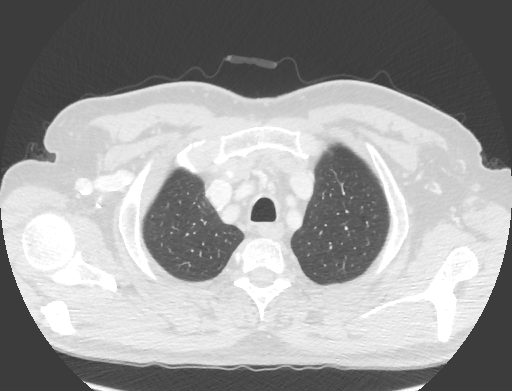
Thoracic CT with intravenous contrast, six axial slices from top to bottom, lung window settings.
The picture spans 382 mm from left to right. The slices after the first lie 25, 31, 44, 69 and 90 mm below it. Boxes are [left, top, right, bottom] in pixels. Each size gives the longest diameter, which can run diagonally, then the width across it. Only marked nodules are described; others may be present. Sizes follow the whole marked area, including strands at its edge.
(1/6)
No marked nodule on this slice.
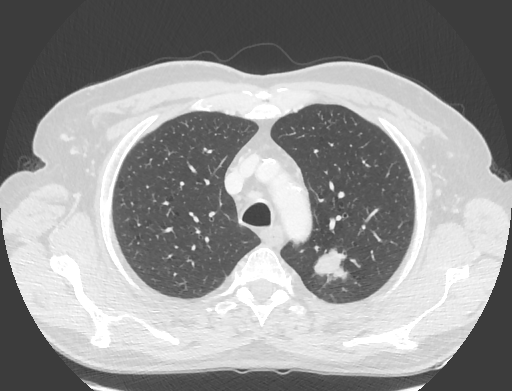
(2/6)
Solid mass in the left upper lung, posterior, about 2.4 x 2.0 cm. It is larger on the slices below. Location on the image: [315, 251, 345, 276].
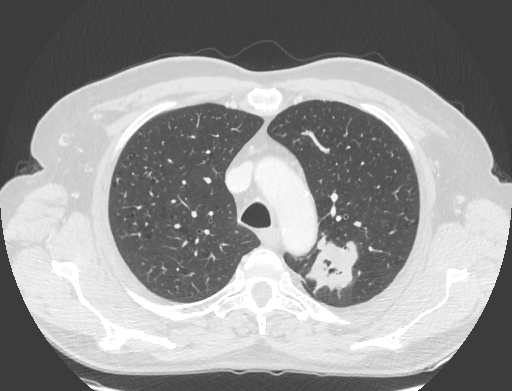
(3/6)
The mass measures about 4.4 x 3.6 cm here. It lies within [307, 237, 356, 289].
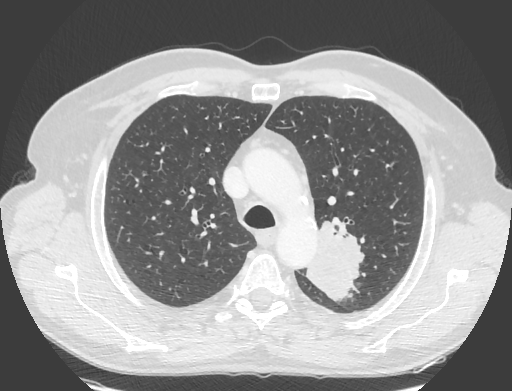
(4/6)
About 6.1 x 4.2 cm here. It is dense throughout, with no ground-glass part. Position: [308, 218, 363, 299].
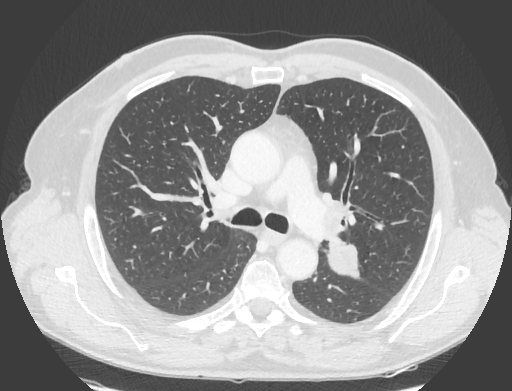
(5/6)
It measures about 3.8 x 2.3 cm on this slice. It is larger on the slices above. Position: [329, 235, 359, 278].
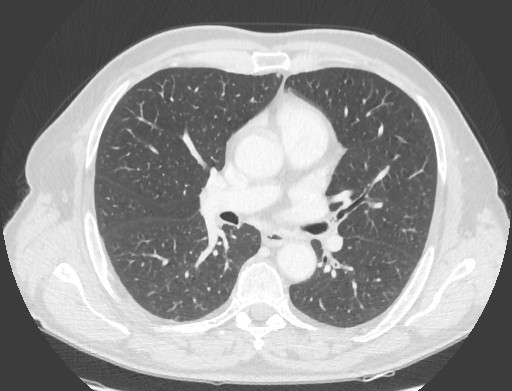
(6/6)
No nodule is marked on this slice.
IMPRESSION: Solid mass in the left upper zone. It has a volume of about 56 mL and a craniocaudal extent of 52 mm.